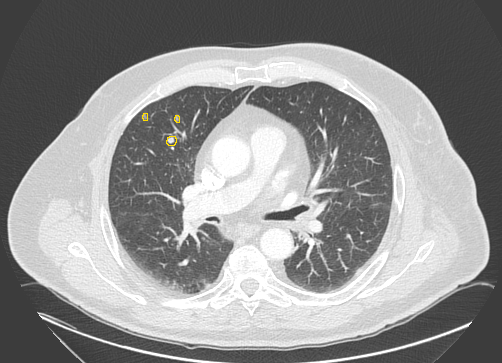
Thoracic CT, contrast-enhanced, axial slice, lung window.
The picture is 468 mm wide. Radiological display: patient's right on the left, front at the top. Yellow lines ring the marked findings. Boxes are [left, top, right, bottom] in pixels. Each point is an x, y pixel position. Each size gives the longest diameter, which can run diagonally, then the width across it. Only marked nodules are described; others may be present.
There are three pulmonary nodules on this slice. (1) 0.5 x 0.4 cm nodule in the right mid zone, anterior, at (145, 115). (2) 0.8 x 0.8 cm nodule in the mid zone of the right lung, anteriorly, surrounded by aerated lung, within [167, 137, 175, 144]. (3) Solid nodule, 0.5 x 0.4 cm, in the mid zone of the right lung, anteriorly, at (177, 118).